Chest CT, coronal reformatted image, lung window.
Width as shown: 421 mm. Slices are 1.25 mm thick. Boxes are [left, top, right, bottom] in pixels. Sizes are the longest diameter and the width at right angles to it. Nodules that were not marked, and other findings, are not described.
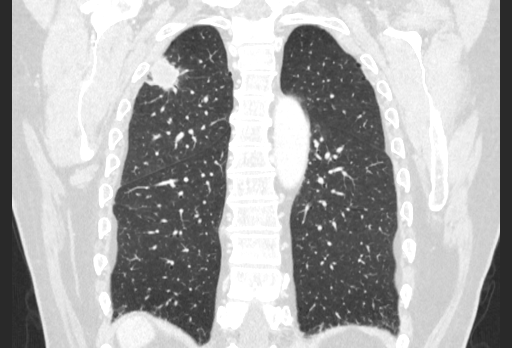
Description: An irregularly shaped solid pulmonary nodule is seen in the right upper zone; it measures about 30 by 29 mm on this plane. It is of uniform soft-tissue density and hides the vessels within it. Location on the image: [146, 56, 181, 91].
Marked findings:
Solid pulmonary nodule in the right upper zone, 30 mm.